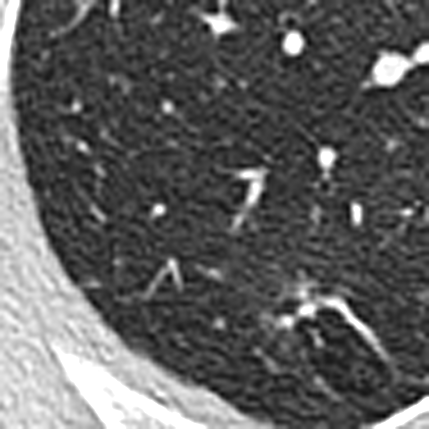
CT of the lungs, four magnified axial slices from top to bottom, lung window settings.
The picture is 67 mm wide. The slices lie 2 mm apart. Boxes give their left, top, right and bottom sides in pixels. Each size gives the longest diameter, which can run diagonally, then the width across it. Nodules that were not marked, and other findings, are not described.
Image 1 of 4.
Solid nodule in the lung, away from the chest wall, about 1.0 x 0.6 cm. It lies within left=279, top=271, right=318, bottom=332.
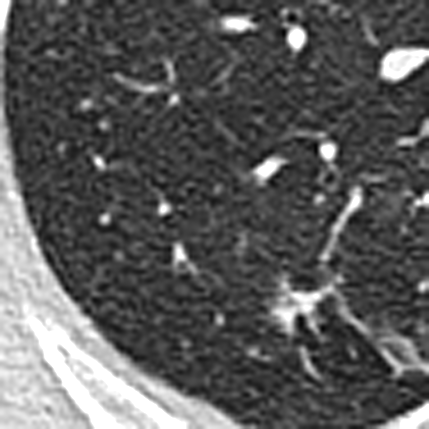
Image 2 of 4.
It measures about 0.8 x 0.6 cm on this slice. It is of uniform soft-tissue density and hides the vessels within it. Its bounding box is left=274, top=292, right=321, bottom=335.
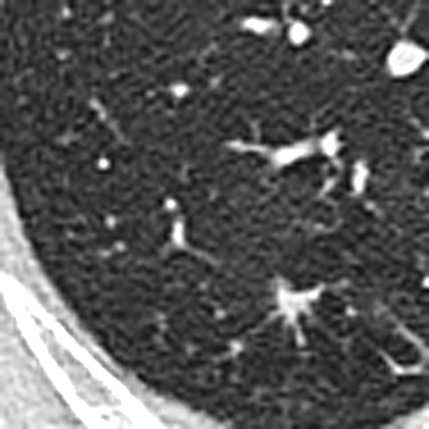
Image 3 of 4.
About 0.8 x 0.8 cm here. Location on the image: left=274, top=280, right=318, bottom=327.
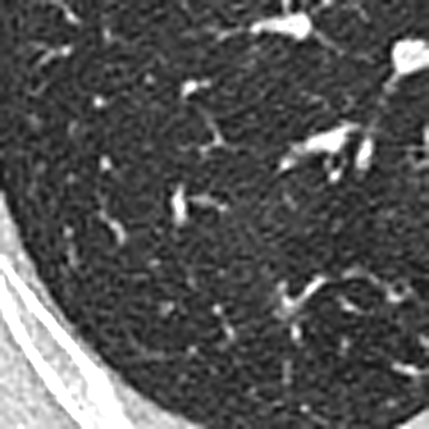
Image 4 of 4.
The nodule measures about 0.8 x 0.2 cm here. Its bounding box is left=285, top=279, right=326, bottom=314.
Conclusion: Solid nodule in the lung, up to 1.0 cm on these images.